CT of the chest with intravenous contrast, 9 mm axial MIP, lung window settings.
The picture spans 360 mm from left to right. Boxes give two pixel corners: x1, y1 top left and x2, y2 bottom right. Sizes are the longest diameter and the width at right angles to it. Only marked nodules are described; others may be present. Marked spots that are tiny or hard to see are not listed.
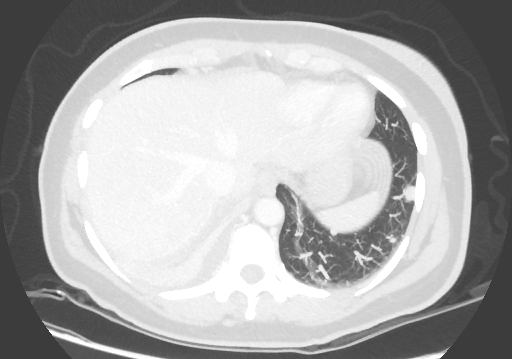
This projection shows at least four nodules. (1) Pulmonary nodule, 0.5 x 0.4 cm, in the left lung, posterior, within x1=301 y1=254 x2=307 y2=260. (2) 0.6 x 0.4 cm pulmonary nodule in the left lung, posterior, within x1=319 y1=266 x2=325 y2=272. (3) Pulmonary nodule, 0.6 x 0.4 cm, in the left lung, posterior, within x1=389 y1=238 x2=397 y2=243. (4) 1.5 x 1.2 cm solid pulmonary nodule in the left lung, within x1=397 y1=184 x2=416 y2=201.